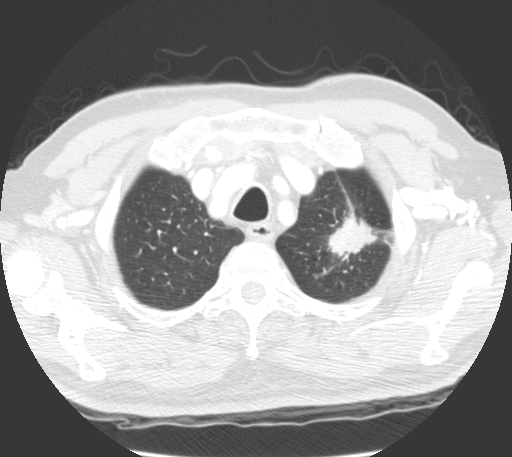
Chest CT, contrast-enhanced, axial image, lung window.
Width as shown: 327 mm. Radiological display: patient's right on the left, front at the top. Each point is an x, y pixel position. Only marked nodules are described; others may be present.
On this image: This slice shows a solid mass of about 32 x 28 mm in the left upper lobe. Position: (352, 237).